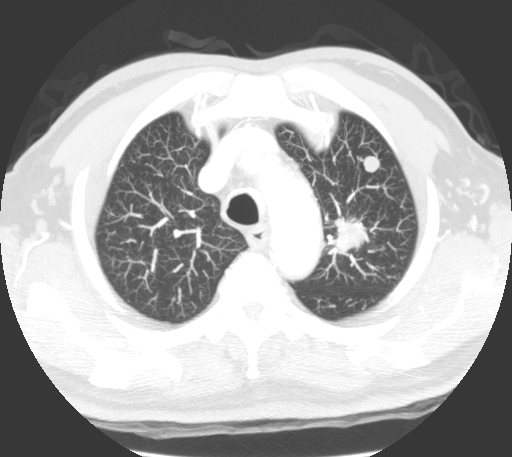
Thoracic CT with intravenous contrast, axial MIP over 11 mm, lung window.
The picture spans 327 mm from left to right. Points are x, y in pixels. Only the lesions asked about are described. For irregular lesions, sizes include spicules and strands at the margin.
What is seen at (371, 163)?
Rounded solid nodule in the left upper lobe, anterior, about 13 by 12 mm.
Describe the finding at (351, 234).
Solid mass in the left upper lobe, about 30 by 27 mm.